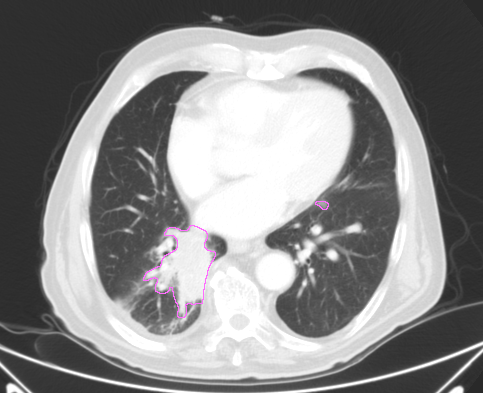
Chest CT with intravenous contrast, transverse slice, lung window.
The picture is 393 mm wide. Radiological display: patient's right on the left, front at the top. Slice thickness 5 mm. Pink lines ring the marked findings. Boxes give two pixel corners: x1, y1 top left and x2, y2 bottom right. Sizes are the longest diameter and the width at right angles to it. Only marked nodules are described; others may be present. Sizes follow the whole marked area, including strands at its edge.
{"findings": "At least two lesions are seen on this slice. (1) 7.5 x 5.4 cm group of merging nodules or irregular mass in the right lower lobe, posterior, within x1=144 y1=226 x2=214 y2=316. (2) Nodule, 1.0 x 0.5 cm, in the lower zone of the left lung, within x1=316 y1=202 x2=327 y2=208.", "impression": "Multiple pulmonary lesions in both lungs, up to 7.5 cm here."}